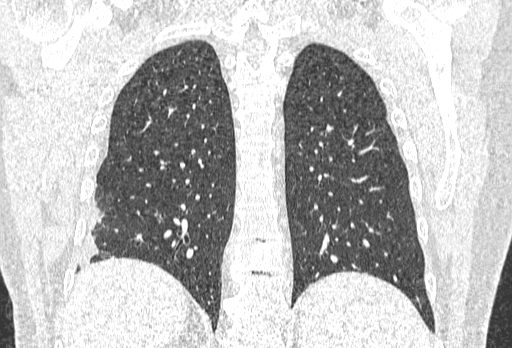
CT of the lungs, contrast-enhanced, coronal reformatted image, lung window (level -600, width 1500 HU).
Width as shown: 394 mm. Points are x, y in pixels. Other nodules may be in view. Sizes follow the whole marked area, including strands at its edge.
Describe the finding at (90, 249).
Elongated, band-like lesion in the right lower lobe, about 52 x 14 mm.